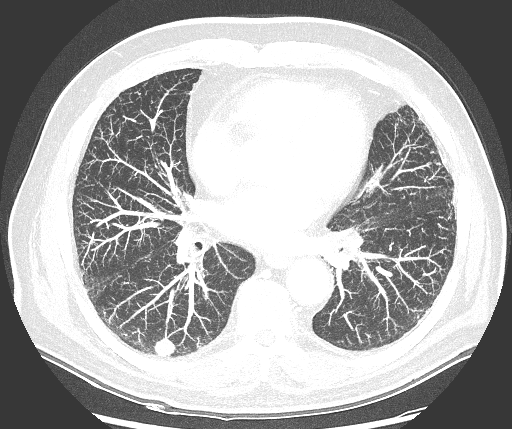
CT of the chest, contrast-enhanced, axial MIP over 11 mm, lung window (level -600, width 1500 HU).
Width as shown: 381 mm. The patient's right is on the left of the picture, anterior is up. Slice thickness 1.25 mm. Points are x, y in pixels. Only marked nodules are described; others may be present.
Findings: There are two pulmonary nodules on this projection. (1) Solid nodule, 16 x 16 mm, in the right mid zone, posteriorly, at (165, 348). (2) Solid mass, 22 x 19 mm, in the left lung, at (350, 238).
Summary: Multiple pulmonary nodules in both lungs, up to 22 mm here.